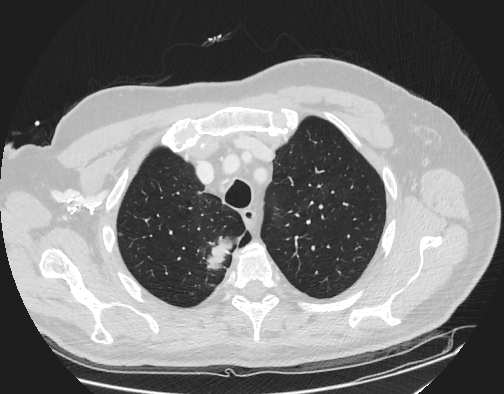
Thoracic CT, six axial slices from top to bottom, lung window (level -450, width 1500 HU).
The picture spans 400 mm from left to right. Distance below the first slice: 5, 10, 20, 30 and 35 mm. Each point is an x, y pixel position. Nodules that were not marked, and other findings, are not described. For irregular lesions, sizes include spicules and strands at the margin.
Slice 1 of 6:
A solid nodule is seen in the right upper lobe; it measures about 29 x 14 mm on this slice. Location on the image: (219, 253).
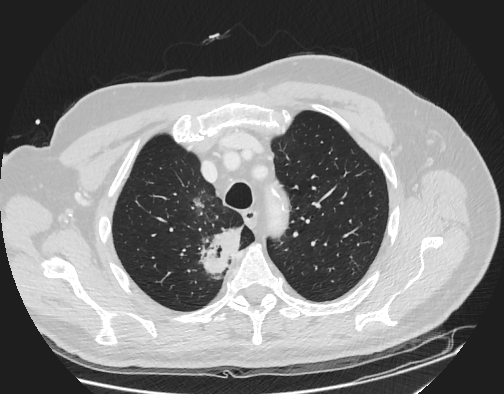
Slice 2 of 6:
Solid mass in the right upper lobe, about 49 x 23 mm. Position: (225, 245).
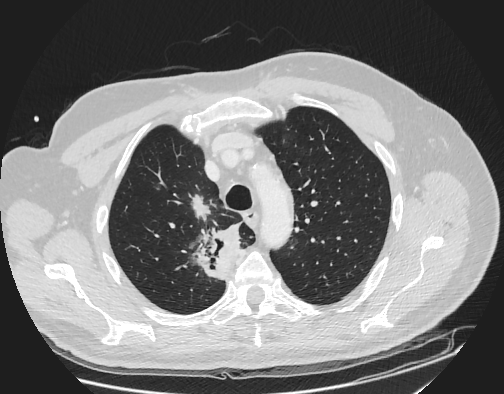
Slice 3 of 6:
This slice shows at least two lesions. (1) Solid nodule, 23 x 13 mm, in the right upper lobe, against the mediastinum or hilum, at (201, 210). (2) Irregular mass or group of merging nodules, 52 x 33 mm, in the right upper lobe, abutting the mediastinal or hilar structures, at (227, 257).
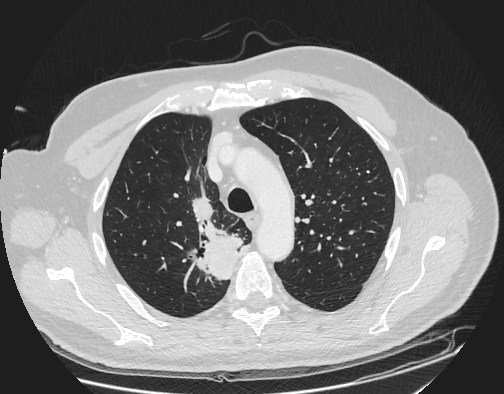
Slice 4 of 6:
A group of merging nodules or irregular mass is seen in the right upper lobe, against the mediastinum or hilum; it measures about 70 x 45 mm on this slice. It is of uniform soft-tissue density and hides the vessels within it. Location on the image: (221, 259).
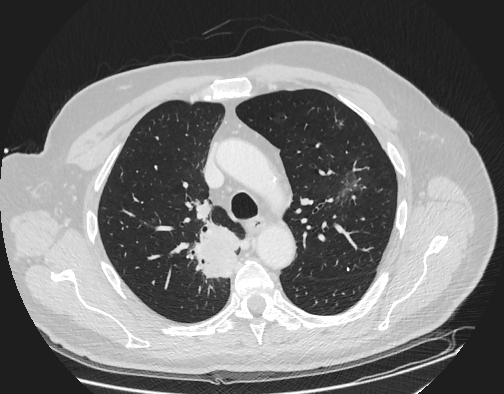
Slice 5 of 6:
An irregular mass or group of merging nodules is seen in the right upper lobe, abutting the mediastinal or hilar structures; it measures about 66 x 44 mm on this slice. Position: (216, 254).
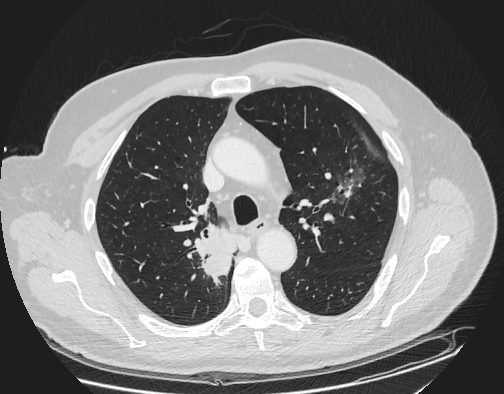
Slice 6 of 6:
This slice shows a solid mass of about 43 x 36 mm in the right upper lobe. It lies at (217, 252).
Conclusion: Multiple pulmonary lesions in the right lung.